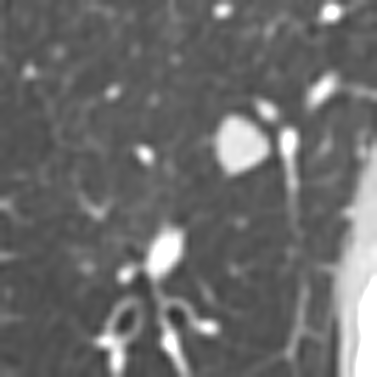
CT of the chest, targeted transverse slice, lung window (level -600, width 1600 HU).
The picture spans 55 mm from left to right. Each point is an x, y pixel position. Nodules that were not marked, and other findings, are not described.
This slice shows a solid nodule of about 7 mm in the lung. Position: (242, 149).